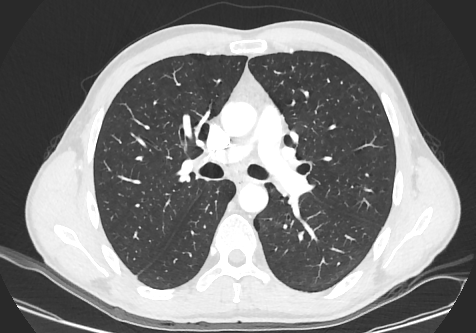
CT of the lungs, three axial slices from top to bottom, lung window.
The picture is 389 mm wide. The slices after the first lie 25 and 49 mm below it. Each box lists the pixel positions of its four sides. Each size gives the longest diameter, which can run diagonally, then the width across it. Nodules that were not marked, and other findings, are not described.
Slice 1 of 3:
No nodule is recorded at this level.
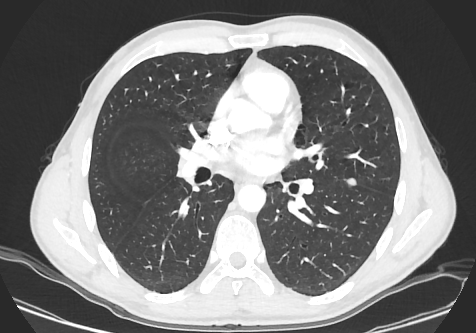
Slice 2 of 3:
This slice shows a solid nodule of about 0.9 x 0.7 cm in the left mid lung. Location on the image: left=347, top=178, right=357, bottom=186.
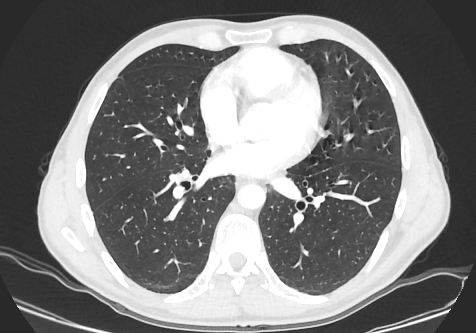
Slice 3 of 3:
No nodule is recorded at this level.
IMPRESSION: Solid nodule in the mid zone of the left lung, up to 0.9 cm on these images.